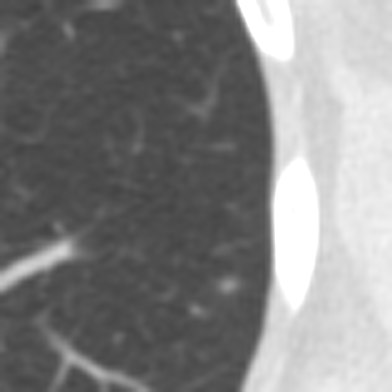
Thoracic CT, targeted axial slice, lung window.
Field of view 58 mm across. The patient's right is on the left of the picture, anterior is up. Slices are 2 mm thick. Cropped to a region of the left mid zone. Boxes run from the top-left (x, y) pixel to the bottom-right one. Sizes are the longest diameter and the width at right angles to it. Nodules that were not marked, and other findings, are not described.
A nodule is seen in the left mid lung, subpleural; it measures about 5 x 3 mm on this slice. Location on the image: (214, 278) to (247, 297).